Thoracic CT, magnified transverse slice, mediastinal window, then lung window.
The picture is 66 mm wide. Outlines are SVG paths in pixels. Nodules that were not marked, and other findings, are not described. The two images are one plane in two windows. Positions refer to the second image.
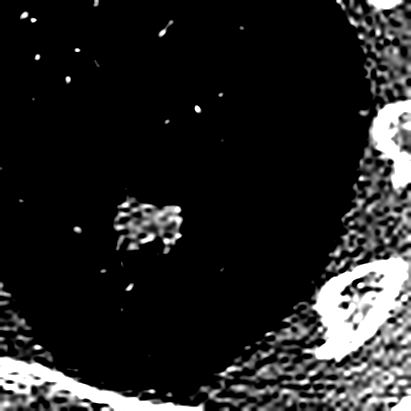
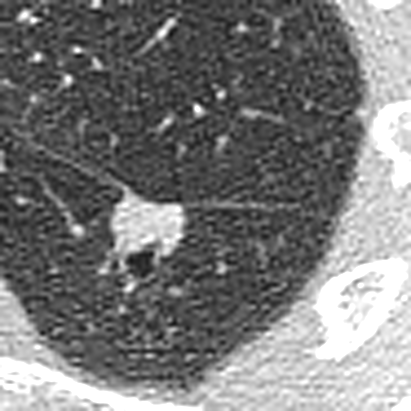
Findings: There is a solid nodule in the lung, surrounded by aerated lung, measuring about 1.4 x 1.3 cm. It is of uniform soft-tissue density and hides the vessels within it. Its edge follows M125 188L111 218L120 254L151 251L170 259L189 231L184 205L148 203Z.
Impression: Solid nodule in the lung, 1.4 cm.